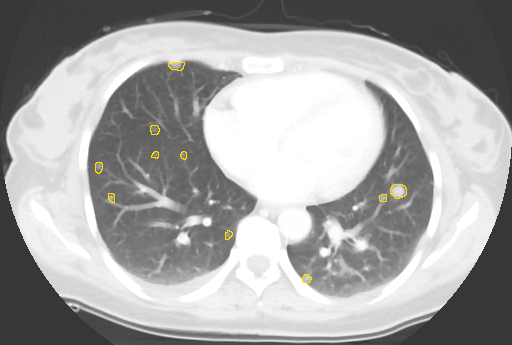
CT of the lungs, contrast-enhanced, transverse slice, lung window.
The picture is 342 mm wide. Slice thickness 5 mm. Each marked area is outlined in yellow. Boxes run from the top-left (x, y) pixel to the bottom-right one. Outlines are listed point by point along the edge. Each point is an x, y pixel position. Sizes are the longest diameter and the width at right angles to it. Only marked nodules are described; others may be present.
On this image: There are ten pulmonary nodules on this slice. (1) Nodule, 0.6 x 0.4 cm, in the lower zone of the right lung, subpleural, at (98, 166). (2) 0.5 x 0.3 cm nodule in the right lower zone, at (111, 196). (3) 0.6 x 0.5 cm nodule in the right lower lung, away from the chest wall, within (151, 126) to (158, 133). (4) Nodule, 0.4 x 0.3 cm, in the right lower zone, away from the chest wall, at (155, 154). (5) Nodule, 1.0 x 0.5 cm, in the lower zone of the right lung, anteriorly, abutting the pleura, outline 169,65 172,68 180,69 183,63 173,63. (6) Nodule, 0.4 x 0.3 cm, in the right lower zone, surrounded by aerated lung, at (183, 155). (7) 0.5 x 0.4 cm nodule in the right lower zone, posteriorly, at (228, 234). (8) 0.5 x 0.5 cm nodule in the lower zone of the left lung, posteriorly, within (303, 275) to (310, 281). (9) Nodule, 0.4 x 0.4 cm, in the left lower zone, surrounded by aerated lung, at (383, 198). (10) 1.0 x 0.9 cm solid nodule in the left lower zone, away from the chest wall, outline 391,189 391,192 396,197 401,196 405,193 405,189 401,185 394,185.
Conclusion: Multiple pulmonary nodules in both lungs, up to 1.0 cm here.